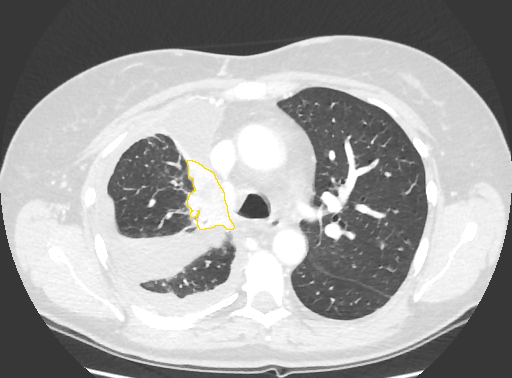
CT of the lungs with intravenous contrast, transverse slice, lung window (level -600, width 1500 HU).
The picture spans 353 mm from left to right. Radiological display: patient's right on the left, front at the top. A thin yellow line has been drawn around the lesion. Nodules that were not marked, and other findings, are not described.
On this image: This slice shows a solid mass of about 56 x 29 mm in the right upper lobe, against the mediastinum or hilum.